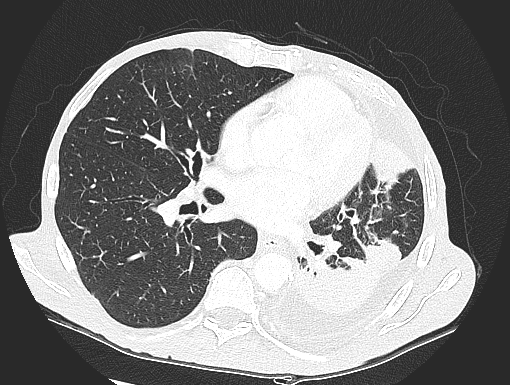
Thoracic CT, contrast-enhanced, whole-chest slice followed by magnified views.
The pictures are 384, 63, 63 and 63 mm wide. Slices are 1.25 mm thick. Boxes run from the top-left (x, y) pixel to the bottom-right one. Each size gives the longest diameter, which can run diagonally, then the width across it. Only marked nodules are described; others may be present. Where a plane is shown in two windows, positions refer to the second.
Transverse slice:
This slice shows a nodule of about 5 x 3 mm in the left lung, posteriorly. Its bounding box is (393, 231) to (399, 234).
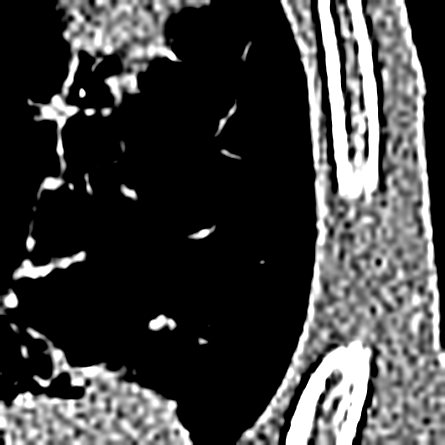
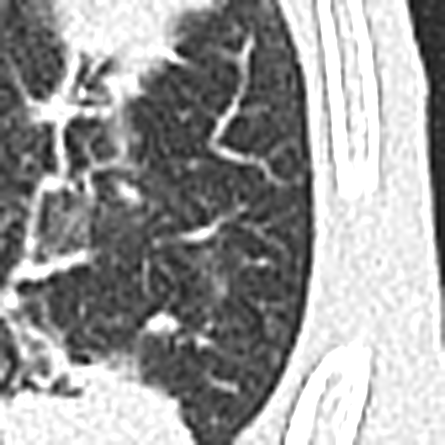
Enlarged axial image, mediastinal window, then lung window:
A nodule is seen in the left lung; it measures about 5 x 3 mm on this slice. Location on the image: (148, 318) to (184, 338).
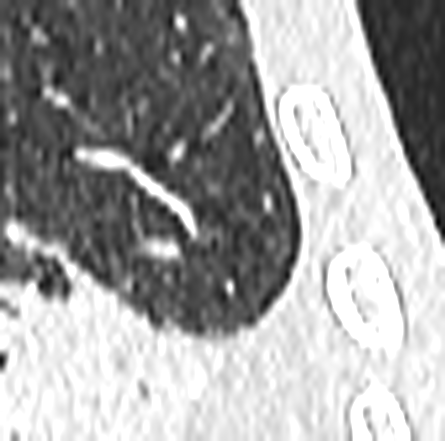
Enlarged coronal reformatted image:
A nodule is seen in the left lung; it measures about 4 mm on this plane. Its bounding box is (150, 238) to (180, 255).
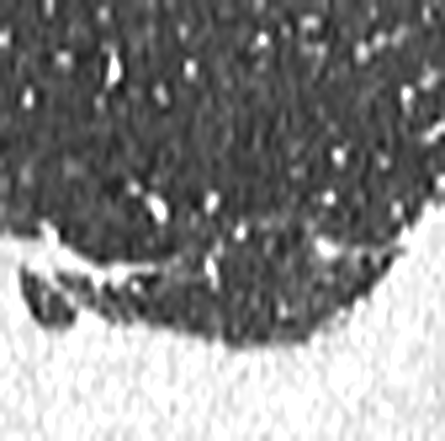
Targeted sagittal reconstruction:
There is a nodule in the left lung, measuring about 3 mm. It lies within (319, 238) to (337, 255).
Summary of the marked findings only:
Nodule in the left lung. It is 5 x 3 mm at its widest and spans 2 mm craniocaudally.